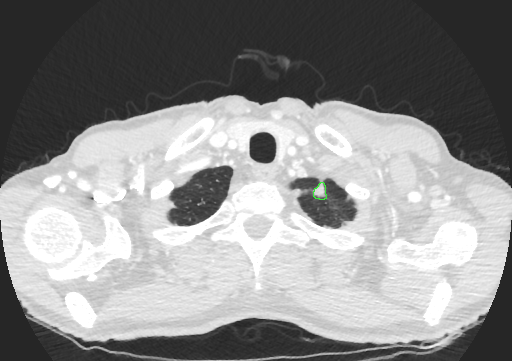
CT of the lungs with intravenous contrast, transverse slice, lung window.
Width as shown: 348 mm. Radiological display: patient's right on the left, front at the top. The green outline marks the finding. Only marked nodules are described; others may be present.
A solid nodule is seen in the left apical lung; it measures about 11 x 9 mm on this slice.